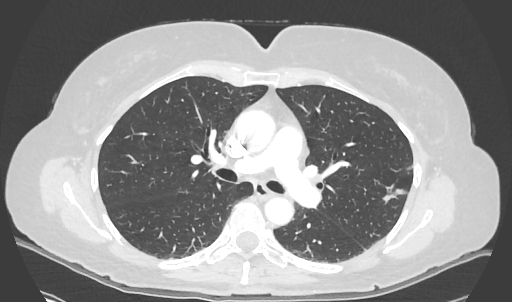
Thoracic CT, contrast-enhanced, transverse slice, lung window (level -600, width 1600 HU).
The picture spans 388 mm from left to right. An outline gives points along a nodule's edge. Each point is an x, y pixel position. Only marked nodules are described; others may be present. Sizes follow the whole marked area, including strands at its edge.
Nodule in the left mid zone, about 2.1 x 0.9 cm. Its edge follows 408,192 403,189 396,189 392,194 386,195 382,199 386,204 392,198 398,199 396,196 397,195 407,194.